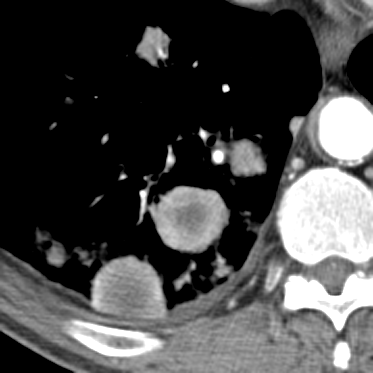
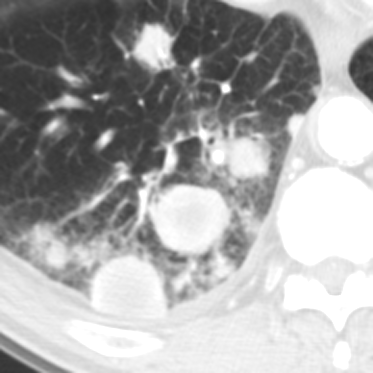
CT of the lungs, axial slice, magnified, mediastinal window, then lung window.
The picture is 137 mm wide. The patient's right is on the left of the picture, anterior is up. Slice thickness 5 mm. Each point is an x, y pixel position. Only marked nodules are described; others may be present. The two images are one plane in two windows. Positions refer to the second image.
{"findings": "There are six pulmonary nodules on this slice. (1) 10 by 8 mm nodule, at (56, 256). (2) Solid mass, 30 by 24 mm, at (129, 287). (3) Nodule, 14 by 13 mm, at (155, 47). (4) 28 by 26 mm solid nodule, at (190, 219). (5) 15 by 14 mm nodule, at (244, 158). (6) 6 by 3 mm nodule, at (295, 124)."}